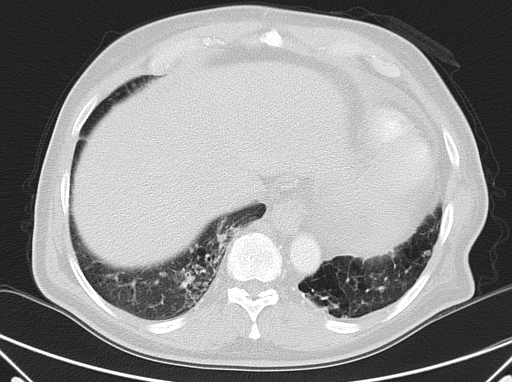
Chest CT with intravenous contrast, transverse slice, lung window (level -450, width 1500 HU).
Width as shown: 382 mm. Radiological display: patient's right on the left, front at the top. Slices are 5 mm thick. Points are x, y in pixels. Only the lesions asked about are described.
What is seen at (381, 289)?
Nodule in the left lower lung, posteriorly, peripheral, about 5 mm. It lies about 10 mm from the chest wall pleura.
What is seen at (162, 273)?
Nodule in the right lung, posterior, about 6 x 4 mm.
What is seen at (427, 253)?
Nodule in the left lower zone, about 5 mm.